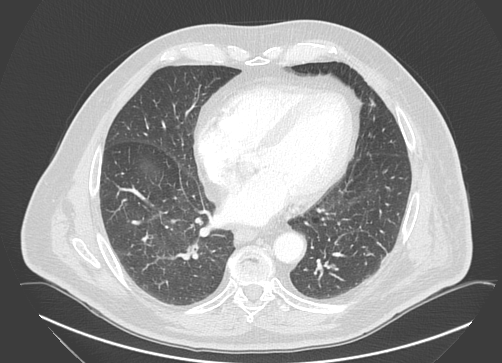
Chest CT, contrast-enhanced, axial slice, lung window.
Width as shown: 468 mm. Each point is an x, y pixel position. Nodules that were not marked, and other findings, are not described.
- Findings: Pulmonary nodule in the lower zone of the right lung, about 0.5 x 0.4 cm.
- Position: (172, 221).